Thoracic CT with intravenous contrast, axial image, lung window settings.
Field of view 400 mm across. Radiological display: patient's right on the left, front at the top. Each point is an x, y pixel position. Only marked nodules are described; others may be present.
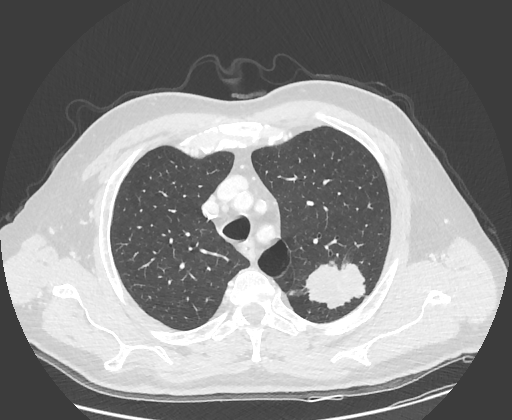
- Findings: Solid mass in the left upper zone, posteriorly, close to the pleura, about 4.6 x 3.7 cm.
- Position: (327, 284).